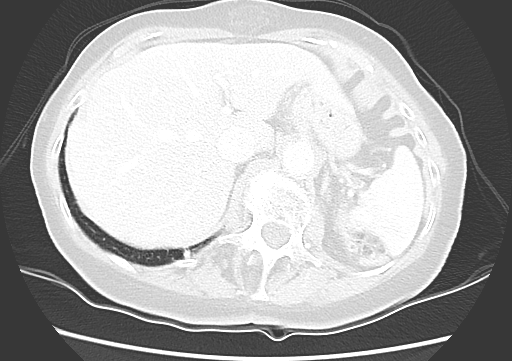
CT of the lungs, an overview slice, then enlarged views.
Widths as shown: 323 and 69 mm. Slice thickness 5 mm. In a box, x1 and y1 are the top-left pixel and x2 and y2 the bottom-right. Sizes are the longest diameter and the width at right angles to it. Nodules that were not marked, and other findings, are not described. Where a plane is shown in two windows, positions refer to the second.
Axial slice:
This slice shows a pulmonary nodule of about 6 x 4 mm in the basal zone of the right lung, posterior, against the costal pleura. Its bounding box is x1=183 y1=250 x2=190 y2=257.
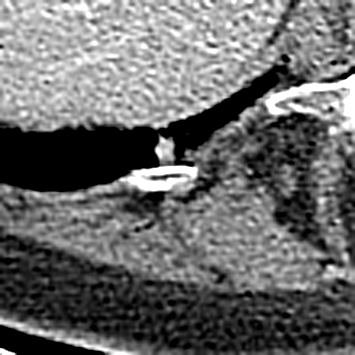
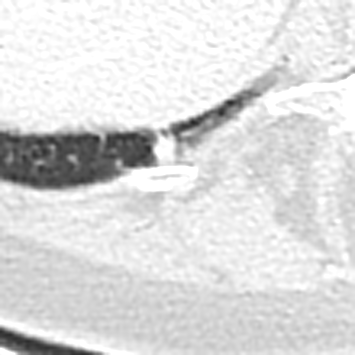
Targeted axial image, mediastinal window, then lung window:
A pulmonary nodule is seen in the right basal zone, against the costal pleura; it measures about 6 x 4 mm on this slice. It lies within x1=152 y1=136 x2=176 y2=160.
Conclusion: Pulmonary nodule in the basal zone of the right lung, up to 6 mm on these images.